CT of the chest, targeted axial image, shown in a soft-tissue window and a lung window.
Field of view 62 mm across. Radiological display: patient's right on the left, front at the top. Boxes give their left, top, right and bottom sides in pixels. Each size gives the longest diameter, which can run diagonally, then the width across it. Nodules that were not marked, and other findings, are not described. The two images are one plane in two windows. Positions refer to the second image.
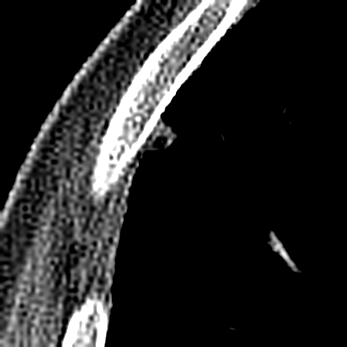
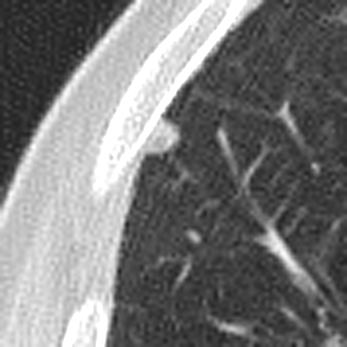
- Findings: There is an ovoid solid nodule in the lung, against the costal pleura, measuring about 8 x 5 mm.
- Position: left=148, top=117, right=182, bottom=159.